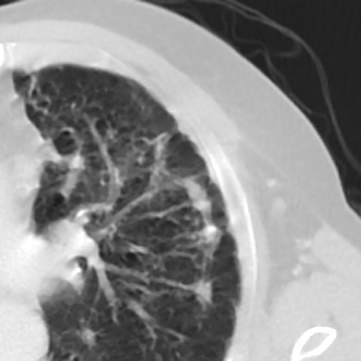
CT of the lungs, four magnified axial slices from top to bottom, lung window.
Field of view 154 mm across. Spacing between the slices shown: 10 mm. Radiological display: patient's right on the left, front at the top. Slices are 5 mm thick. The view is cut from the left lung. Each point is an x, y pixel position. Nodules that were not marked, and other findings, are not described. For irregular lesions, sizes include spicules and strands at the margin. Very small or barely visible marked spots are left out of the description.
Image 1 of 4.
At least three lesions are seen on this slice. (1) Nodule, 0.8 x 0.5 cm, in the left lung, at (88, 338). (2) 3.1 x 1.1 cm group of merging nodules or irregular mass in the left lung, at (199, 200). (3) Nodule, 1.2 x 0.8 cm, in the left lung, abutting the pleura, at (202, 290).
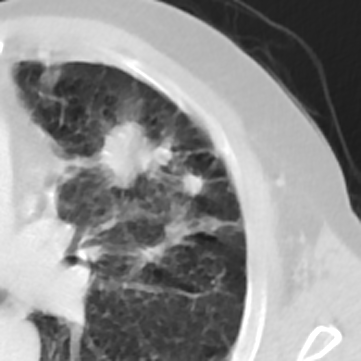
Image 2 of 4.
At least three lesions are seen on this slice. (1) Nodule, 1.1 x 0.8 cm, in the left lung, abutting the pleura, at (51, 79). (2) Solid mass, 3.1 x 2.9 cm, in the left lung, peripheral, at (130, 154). (3) Irregular nodule or cluster of touching nodules, 2.5 x 1.3 cm, in the left lung, peripheral, at (178, 229).
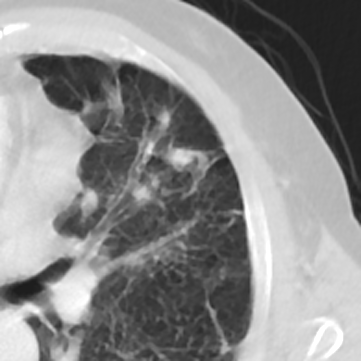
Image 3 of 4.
There are four pulmonary nodules on this slice. (1) Nodule, 1.1 x 0.8 cm, in the left lung, at (90, 202). (2) 1.5 x 0.9 cm solid nodule in the left lung, at (113, 101). (3) Nodule, 0.8 x 0.8 cm, in the left lung, away from the chest wall, at (142, 192). (4) 2.0 x 1.4 cm solid nodule in the left lung, at (184, 160).
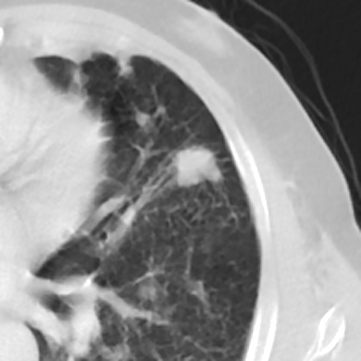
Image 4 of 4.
At least five nodules are seen on this slice. (1) 0.7 x 0.5 cm nodule in the left lung, close to the pleura, at (81, 77). (2) 0.9 x 0.7 cm nodule in the left lung, abutting the pleura, at (125, 68). (3) 0.9 x 0.7 cm nodule in the left lung, at (145, 291). (4) Cluster of touching nodules or irregular nodule, 1.3 x 0.7 cm, in the left lung, at (143, 119). (5) Solid nodule, 2.3 x 2.2 cm, in the left lung, at (194, 167).
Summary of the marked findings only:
These slices show multiple lesions in the left lung.